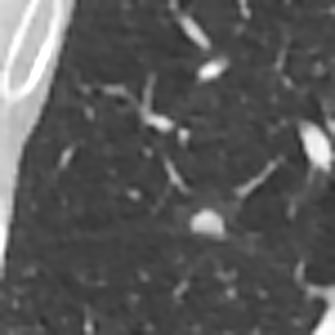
CT of the lungs, axial image, magnified, lung window (level -500, width 1500 HU).
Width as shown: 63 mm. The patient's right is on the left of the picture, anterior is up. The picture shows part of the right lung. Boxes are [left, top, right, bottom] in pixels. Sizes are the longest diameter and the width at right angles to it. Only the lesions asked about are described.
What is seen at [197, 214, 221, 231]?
Solid lung nodule in the right lung, about 5 mm.